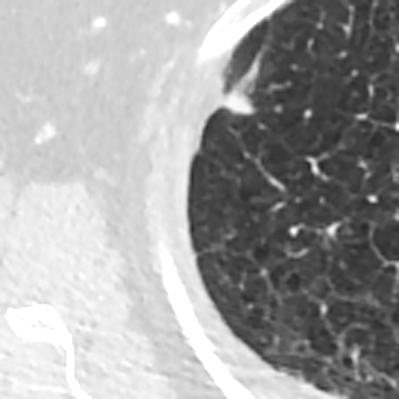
Chest CT, series of six enlarged axial images, cranial to caudal, lung window (level -550, width 1400 HU).
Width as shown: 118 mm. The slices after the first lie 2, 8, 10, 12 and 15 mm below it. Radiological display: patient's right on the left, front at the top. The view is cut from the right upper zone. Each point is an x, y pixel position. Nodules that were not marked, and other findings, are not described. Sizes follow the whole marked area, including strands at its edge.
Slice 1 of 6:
Solid nodule in the upper zone of the right lung, about 10 x 7 mm. It is larger on the slices below. It lies at (237, 103).
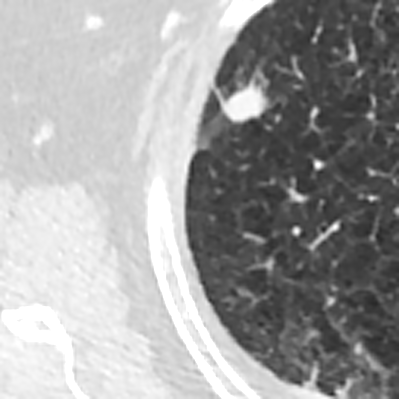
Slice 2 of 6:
It measures about 14 x 12 mm on this slice.
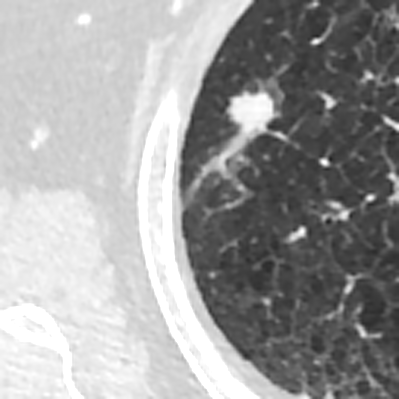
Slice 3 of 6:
The nodule measures about 19 x 13 mm here.
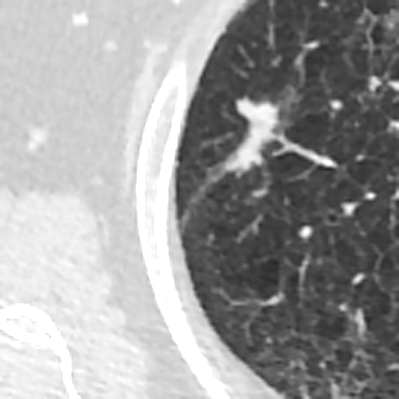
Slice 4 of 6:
It measures about 24 x 16 mm on this slice. It is dense throughout, with no ground-glass part.
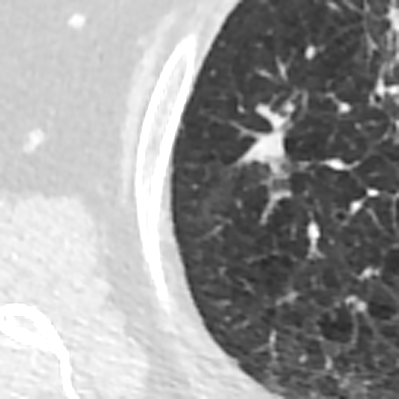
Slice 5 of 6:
At this level it is about 20 x 15 mm.
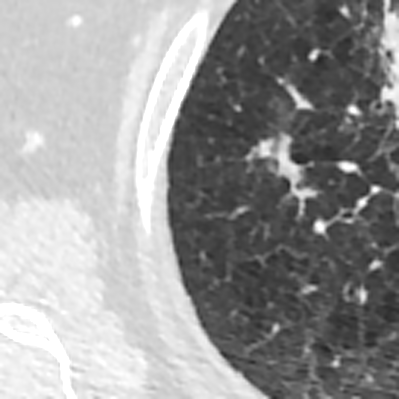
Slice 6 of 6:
At this level it is about 17 x 10 mm.
Conclusion: Solid nodule in the right upper zone, up to 24 mm on these images.